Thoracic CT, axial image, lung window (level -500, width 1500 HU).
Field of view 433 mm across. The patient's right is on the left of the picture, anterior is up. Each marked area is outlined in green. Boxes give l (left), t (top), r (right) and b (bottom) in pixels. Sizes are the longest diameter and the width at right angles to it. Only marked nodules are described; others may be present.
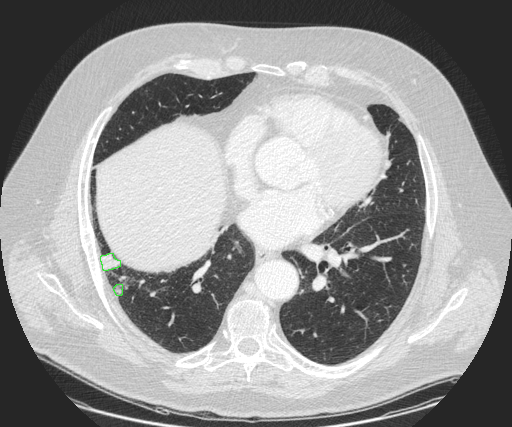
Description: This slice shows two pulmonary nodules. (1) 1.7 x 1.5 cm solid nodule in the right lower zone, in contact with the chest wall pleura, within l=101, t=254, r=119, b=269. (2) 0.8 x 0.7 cm nodule in the right lower zone, posteriorly, against the costal pleura, within l=114, t=285, r=121, b=294.
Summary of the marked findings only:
Two pulmonary nodules in the right lung, the largest 1.7 cm on this slice.